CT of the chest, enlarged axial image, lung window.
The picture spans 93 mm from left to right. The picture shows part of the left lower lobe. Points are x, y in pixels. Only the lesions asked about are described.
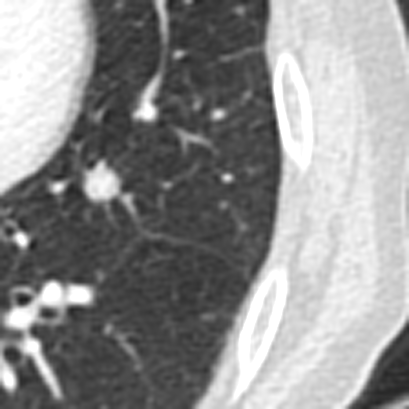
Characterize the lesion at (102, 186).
Solid pulmonary nodule in the left lower lobe, away from the chest wall, about 9 mm. It is dense throughout, with no ground-glass part.